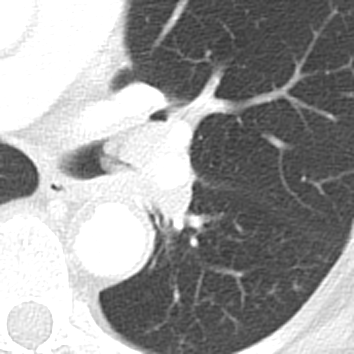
Chest CT, six magnified axial slices from top to bottom, lung window settings.
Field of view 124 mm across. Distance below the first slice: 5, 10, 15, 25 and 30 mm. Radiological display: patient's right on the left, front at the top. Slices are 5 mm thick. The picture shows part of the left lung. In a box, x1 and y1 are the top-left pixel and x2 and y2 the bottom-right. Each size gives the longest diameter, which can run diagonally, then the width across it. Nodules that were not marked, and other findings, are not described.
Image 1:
This slice shows a solid lung mass of about 32 by 16 mm in the left lung. Its bounding box is x1=101 y1=115 x2=178 y2=172.
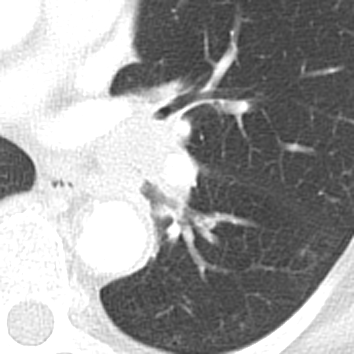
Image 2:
About 30 by 21 mm here. Location on the image: x1=97 y1=121 x2=176 y2=176.
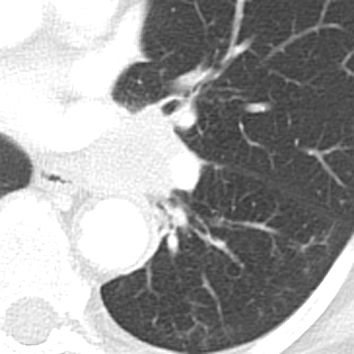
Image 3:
At this level it is about 50 by 33 mm. It is of uniform soft-tissue density and hides the vessels within it. Location on the image: x1=43 y1=108 x2=182 y2=203.
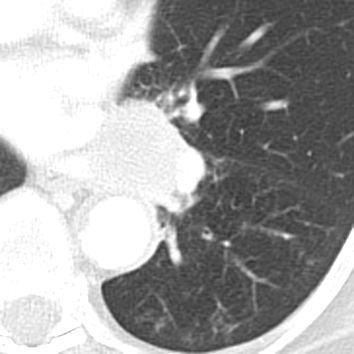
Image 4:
It measures about 39 by 35 mm on this slice. Location on the image: x1=84 y1=99 x2=188 y2=201.
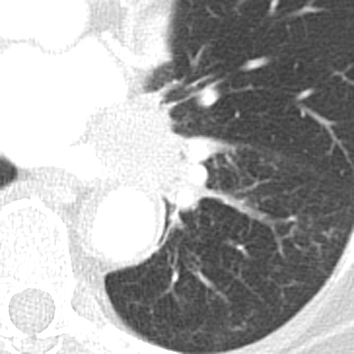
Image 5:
About 42 by 37 mm here. Location on the image: x1=89 y1=89 x2=195 y2=199.
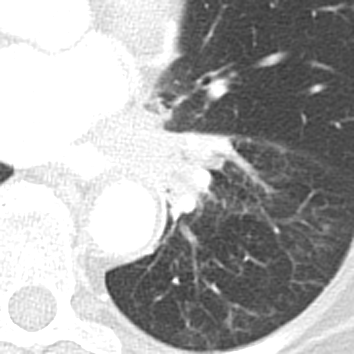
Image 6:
The lung mass measures about 47 by 33 mm here. It lies within x1=90 y1=104 x2=221 y2=201.
Conclusion: Solid lung mass in the left lung, up to 50 mm on these images.